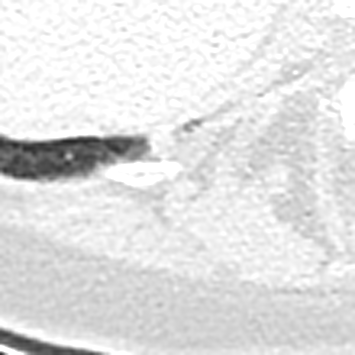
CT of the chest, magnified transverse slice, lung window.
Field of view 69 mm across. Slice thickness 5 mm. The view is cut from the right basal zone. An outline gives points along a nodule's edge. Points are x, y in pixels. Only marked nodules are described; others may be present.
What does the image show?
A nodule is seen in the right basal lung, abutting the pleura; it measures about 5 x 3 mm on this slice.
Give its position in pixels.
Its edge follows (173, 134) (161, 132) (151, 137) (149, 147) (160, 150) (173, 140).